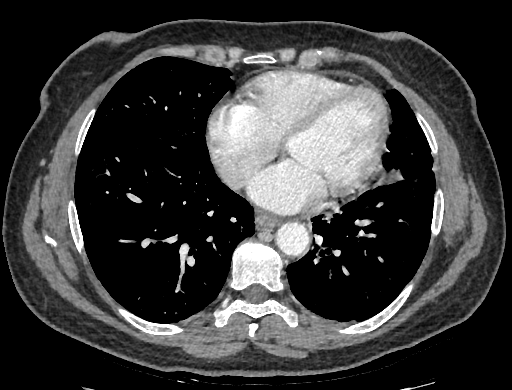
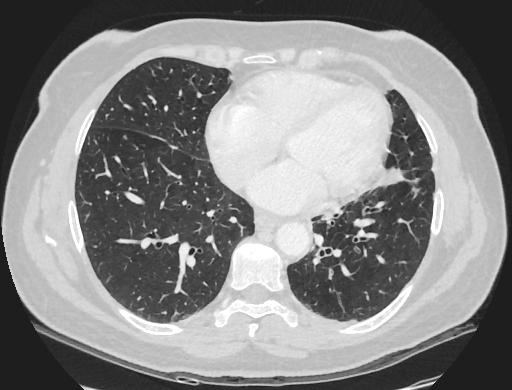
CT of the chest with intravenous contrast, transverse slice, mediastinal window, then lung window.
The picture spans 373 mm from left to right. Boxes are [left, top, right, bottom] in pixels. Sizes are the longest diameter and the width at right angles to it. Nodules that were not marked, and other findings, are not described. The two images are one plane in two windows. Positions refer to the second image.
On this image: There is a solid nodule in the left lower lung, measuring about 29 x 16 mm. Location on the image: [371, 166, 407, 191].
Summary: Solid nodule in the lower zone of the left lung, 29 mm.